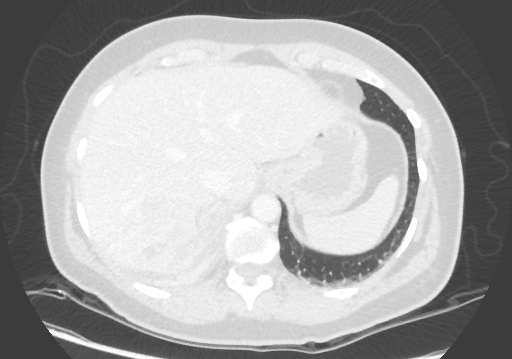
Chest CT, axial image, lung window settings.
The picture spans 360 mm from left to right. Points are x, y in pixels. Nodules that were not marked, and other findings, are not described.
- Findings: This slice shows a nodule of about 0.4 x 0.3 cm in the left lung, posterior.
- Position: It lies at (380, 260).